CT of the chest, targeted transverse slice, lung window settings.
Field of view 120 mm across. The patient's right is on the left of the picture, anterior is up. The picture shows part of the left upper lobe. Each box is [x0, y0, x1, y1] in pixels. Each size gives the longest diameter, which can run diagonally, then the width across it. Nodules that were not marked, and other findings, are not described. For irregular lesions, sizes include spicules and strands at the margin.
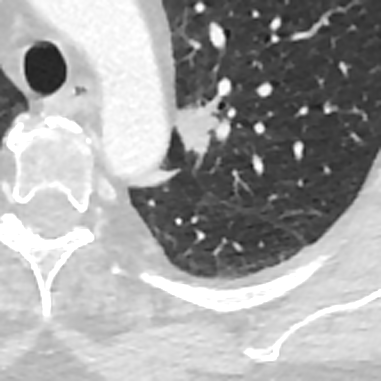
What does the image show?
This slice shows an irregularly shaped solid lung nodule of about 1.8 x 1.3 cm in the left upper lobe.
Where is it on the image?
Position: [178, 99, 220, 153].